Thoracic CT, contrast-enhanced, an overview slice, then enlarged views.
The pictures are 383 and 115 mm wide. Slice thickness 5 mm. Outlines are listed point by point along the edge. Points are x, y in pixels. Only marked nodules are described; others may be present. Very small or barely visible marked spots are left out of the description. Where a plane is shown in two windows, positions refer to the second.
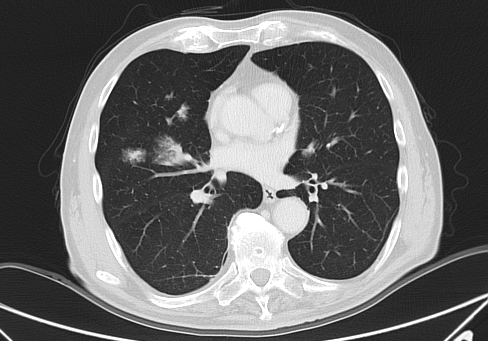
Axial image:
There are three pulmonary nodules on this slice. (1) 21 x 18 mm nodule in the right lung, surrounded by aerated lung, outline (121, 149) (123, 162) (127, 162) (130, 164) (135, 164) (137, 162) (144, 162) (146, 151) (143, 148) (139, 147) (135, 149) (132, 146) (130, 146) (127, 148). (2) 27 x 24 mm nodule in the right lung, away from the chest wall, outline (164, 135) (156, 142) (157, 151) (154, 157) (155, 163) (168, 165) (179, 164) (184, 160) (183, 150) (172, 138). (3) Nodule, 16 x 12 mm, in the right lung, anteriorly, away from the chest wall, outline (185, 101) (176, 111) (178, 116) (184, 121) (186, 121) (187, 119) (187, 113) (190, 108).
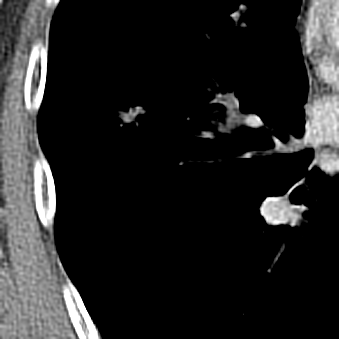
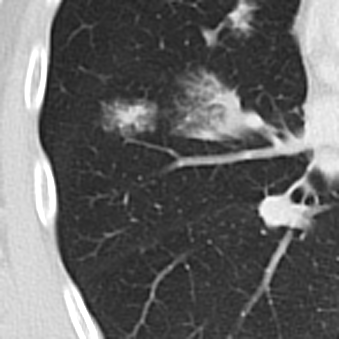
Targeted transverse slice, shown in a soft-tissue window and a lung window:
At least two nodules are seen on this slice. (1) 21 x 18 mm nodule, away from the chest wall, outline (100, 101) (101, 123) (105, 133) (132, 137) (137, 133) (152, 133) (156, 127) (158, 107) (150, 99) (141, 97) (132, 101) (126, 95) (120, 95) (114, 99). (2) 27 x 24 mm nodule, surrounded by aerated lung, outline (199, 69) (180, 86) (182, 107) (175, 121) (176, 131) (183, 137) (205, 137) (209, 140) (234, 137) (246, 127) (243, 104) (217, 76).
Summary: Multiple pulmonary nodules in the right lung.